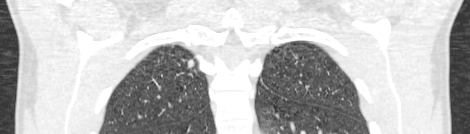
CT of the lungs, coronal reformat, lung window.
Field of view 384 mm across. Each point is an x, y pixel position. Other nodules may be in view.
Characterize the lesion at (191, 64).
Solid nodule in the right lung, about 8 x 6 mm. It is dense throughout, with no ground-glass part.